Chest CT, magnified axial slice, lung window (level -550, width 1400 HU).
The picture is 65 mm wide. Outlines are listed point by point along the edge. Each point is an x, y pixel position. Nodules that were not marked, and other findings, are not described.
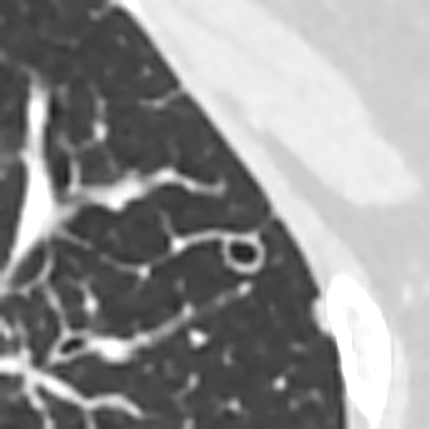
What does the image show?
There is a nodule in the lung, subpleural, measuring about 7 mm.
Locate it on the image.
Outline: 236,235 227,262 247,273 266,273 263,237.